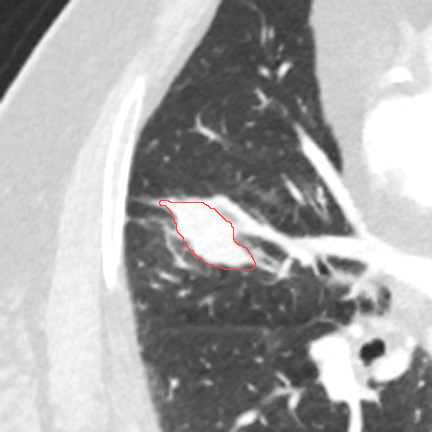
Thoracic CT, enlarged axial image, lung window (level -550, width 1400 HU).
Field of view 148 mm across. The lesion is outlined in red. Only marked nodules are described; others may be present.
- Findings: There is a solid mass in the lung, subpleural, measuring about 38 x 16 mm.